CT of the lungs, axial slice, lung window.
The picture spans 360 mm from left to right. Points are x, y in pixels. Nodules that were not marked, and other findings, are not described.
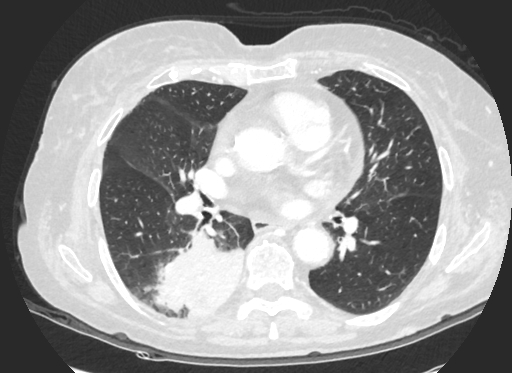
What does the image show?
Solid mass in the mid zone of the right lung, posteriorly, about 7.3 x 6.0 cm.
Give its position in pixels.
Position: (202, 278).